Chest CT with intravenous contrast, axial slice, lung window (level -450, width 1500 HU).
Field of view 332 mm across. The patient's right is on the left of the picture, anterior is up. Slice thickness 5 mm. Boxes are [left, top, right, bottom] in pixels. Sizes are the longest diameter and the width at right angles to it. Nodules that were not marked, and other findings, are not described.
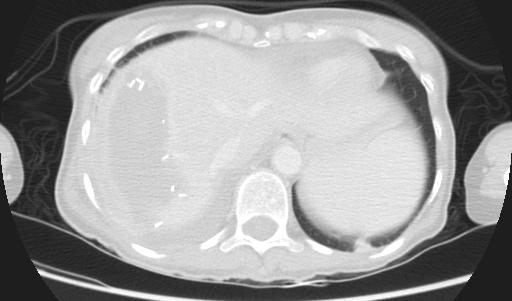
Solid lesion in the left lung, posterior, about 14 by 9 mm. Its bounding box is [352, 239, 373, 252].